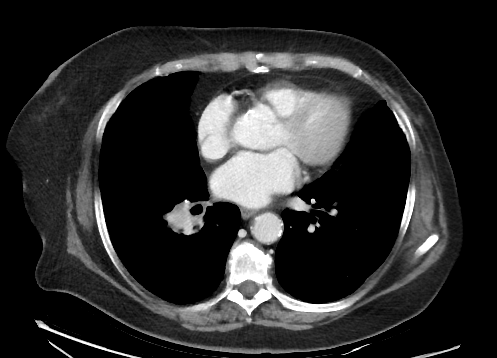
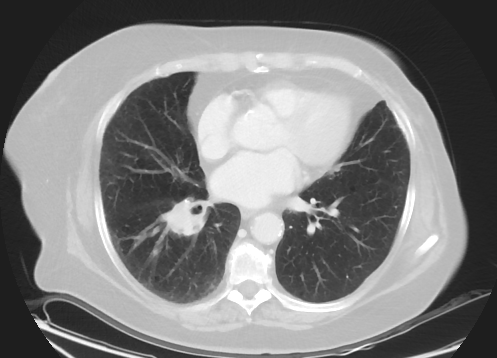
CT of the lungs with intravenous contrast, axial image, mediastinal window, then lung window.
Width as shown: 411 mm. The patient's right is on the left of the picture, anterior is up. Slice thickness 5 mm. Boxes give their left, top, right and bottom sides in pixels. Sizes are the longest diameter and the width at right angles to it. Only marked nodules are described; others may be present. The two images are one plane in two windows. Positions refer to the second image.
Findings: There is a solid mass in the right lung, measuring about 36 x 32 mm. On the soft-tissue window it remains visible, about 80 HU. Its bounding box is left=161, top=197, right=203, bottom=235.
IMPRESSION: Solid mass in the right lung, 36 mm.